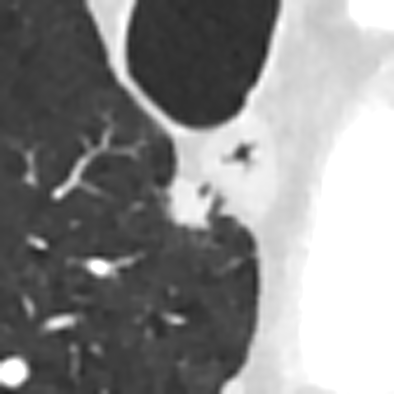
Chest CT, five enlarged axial slices from top to bottom, lung window.
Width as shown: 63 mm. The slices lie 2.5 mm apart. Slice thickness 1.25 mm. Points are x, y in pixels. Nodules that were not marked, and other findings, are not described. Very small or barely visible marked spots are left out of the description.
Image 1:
A solid nodule is seen in the lung; it measures about 0.8 x 0.6 cm on this slice. It lies at (190, 206).
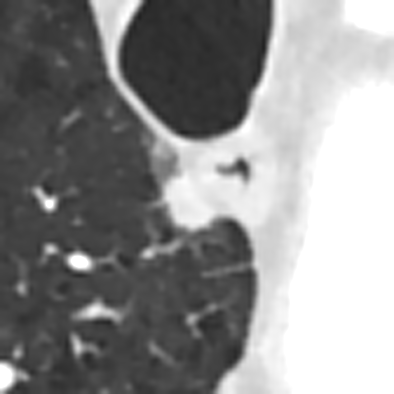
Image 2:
There is a solid nodule in the lung, measuring about 0.9 x 0.7 cm. It lies at (192, 211).
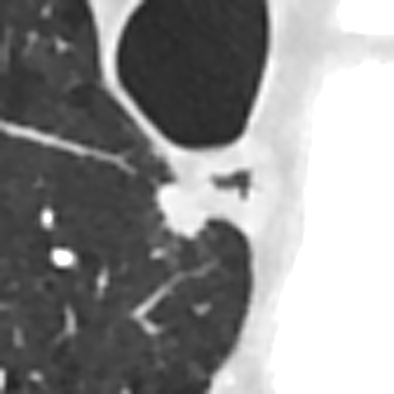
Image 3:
Solid nodule in the lung, about 1.0 x 0.6 cm. It is of uniform soft-tissue density and hides the vessels within it. It lies at (180, 209).
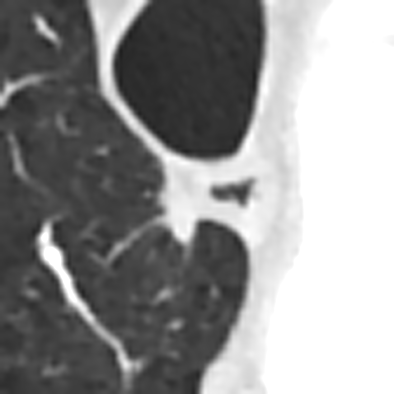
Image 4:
This slice shows a solid nodule of about 1.0 x 0.5 cm in the lung.
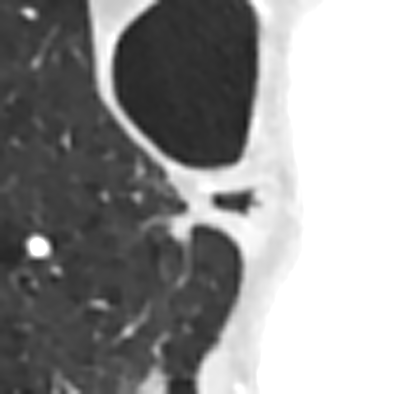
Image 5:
This slice shows a solid nodule of about 0.4 x 0.3 cm in the lung. This slice passes near its lower edge. Position: (183, 226).
IMPRESSION: Solid nodule in the lung, up to 1.0 cm on these images.